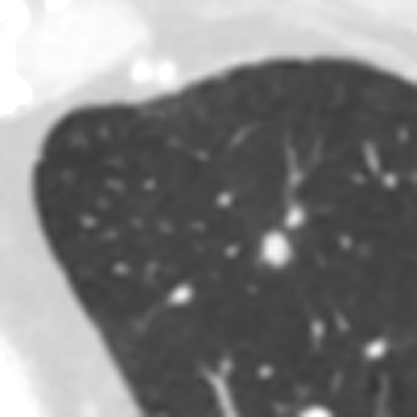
Chest CT, four magnified axial slices from top to bottom, lung window.
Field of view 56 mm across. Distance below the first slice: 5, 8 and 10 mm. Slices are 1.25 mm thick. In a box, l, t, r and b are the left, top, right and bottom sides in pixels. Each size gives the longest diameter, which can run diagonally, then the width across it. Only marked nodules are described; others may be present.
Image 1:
A solid nodule is seen in the lung; it measures about 4 mm on this slice. It is larger on the slices below. Location on the image: l=267, t=238, r=290, b=266.
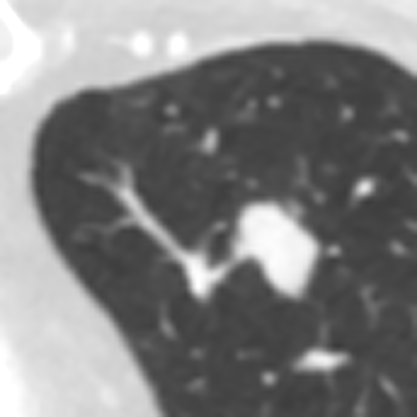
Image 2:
This slice shows a solid nodule of about 13 x 10 mm in the lung, away from the chest wall. It is dense throughout, with no ground-glass part. Its bounding box is l=242, t=205, r=319, b=294.
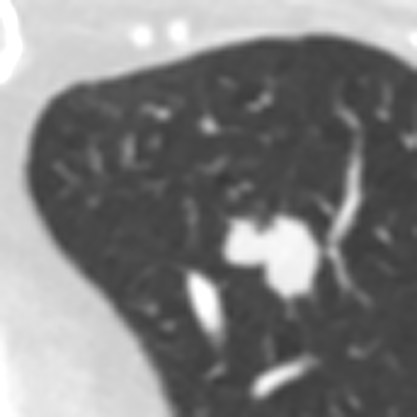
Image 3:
This slice shows a solid nodule of about 13 x 9 mm in the lung, away from the chest wall. Its bounding box is l=228, t=223, r=314, b=294.
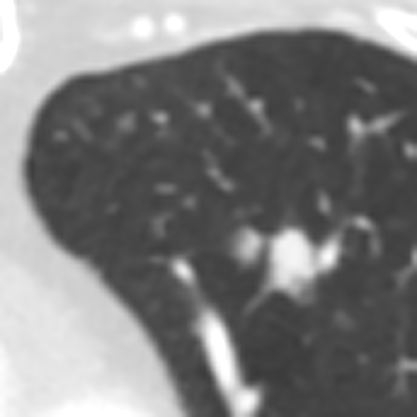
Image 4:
A solid nodule is seen in the lung; it measures about 7 x 5 mm on this slice. It is larger on the slices above. It lies within l=276, t=233, r=309, b=280.
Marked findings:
Solid nodule in the lung. It measures 13 x 10 mm on its widest slice and 12 mm from top to bottom, volume about 640 mm³.